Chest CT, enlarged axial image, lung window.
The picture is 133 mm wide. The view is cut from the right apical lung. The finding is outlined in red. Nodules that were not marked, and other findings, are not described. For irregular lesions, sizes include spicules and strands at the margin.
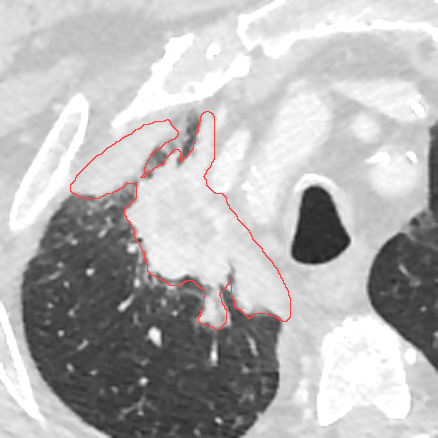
- Findings: A solid mass is seen in the apical zone of the right lung; it measures about 7.7 x 5.5 cm on this slice.
- Appearance: It is dense throughout, with no ground-glass part.
- Impression: Right apical zone: solid mass, 7.7 cm.